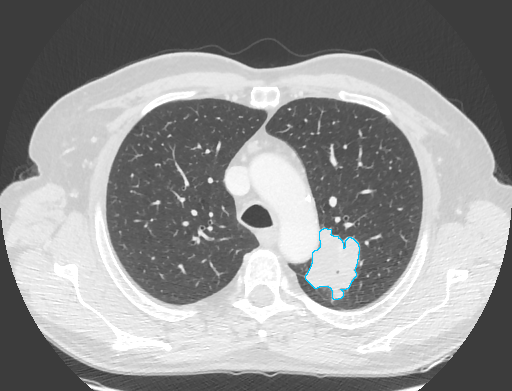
CT of the chest, transverse slice, lung window (level -600, width 1600 HU).
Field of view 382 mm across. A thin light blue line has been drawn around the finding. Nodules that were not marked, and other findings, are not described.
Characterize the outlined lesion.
A solid mass is seen in the left upper zone, posterior, abutting the mediastinal or hilar structures; it measures about 53 by 43 mm on this slice.